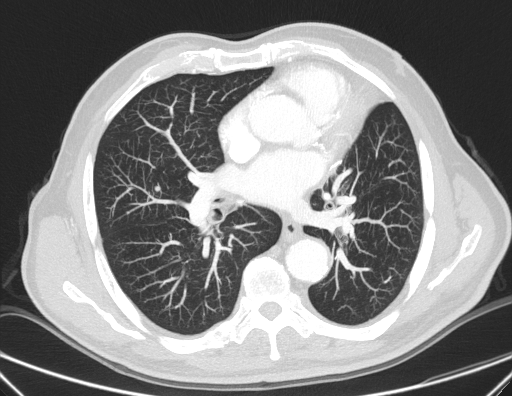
CT of the lungs, 9 mm axial MIP, lung window.
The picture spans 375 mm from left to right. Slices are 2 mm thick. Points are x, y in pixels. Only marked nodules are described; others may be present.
Findings: A nodule is seen in the right mid lung; it measures about 0.6 x 0.5 cm on this projection. Location on the image: (158, 189).
Summary: Right mid lung: nodule, 0.6 cm in average diameter.